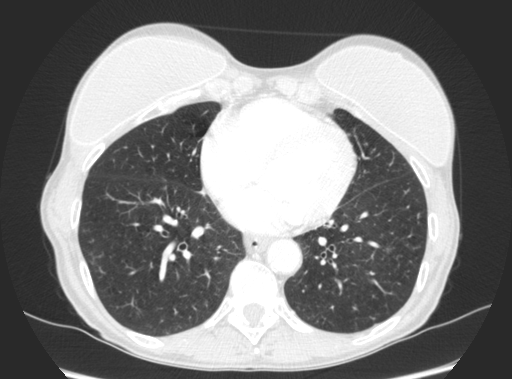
Thoracic CT, axial slice, lung window settings.
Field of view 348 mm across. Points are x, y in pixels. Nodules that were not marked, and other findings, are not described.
- Findings: Lung nodule in the left lung, anteriorly, about 3 mm. This slice passes near its lower edge.
- Position: It lies at (349, 134).